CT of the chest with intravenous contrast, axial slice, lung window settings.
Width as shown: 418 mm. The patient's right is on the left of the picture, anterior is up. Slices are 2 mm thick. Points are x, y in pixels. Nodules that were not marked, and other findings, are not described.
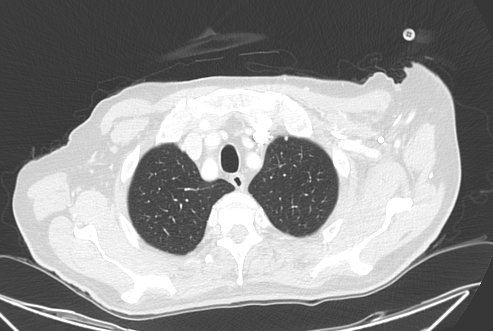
- Findings: There is a lung nodule in the left apical zone, anterior, against the costal pleura, measuring about 5 mm.
- Position: It lies at (286, 137).
- Impression: Lung nodule in the left apical lung, mean diameter 4 mm.